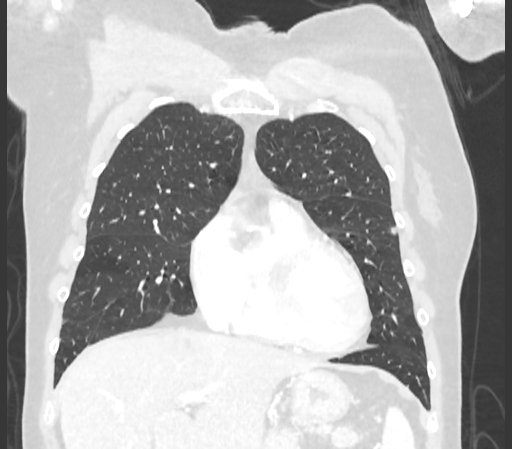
CT of the lungs, contrast-enhanced, coronal reformatted image, lung window (level -600, width 1500 HU).
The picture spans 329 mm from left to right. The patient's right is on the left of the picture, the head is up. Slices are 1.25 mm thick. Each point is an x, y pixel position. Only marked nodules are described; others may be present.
On this image: Nodule in the left mid lung, about 0.5 x 0.4 cm. Location on the image: (394, 229).
IMPRESSION: Left mid zone: nodule, 0.5 cm.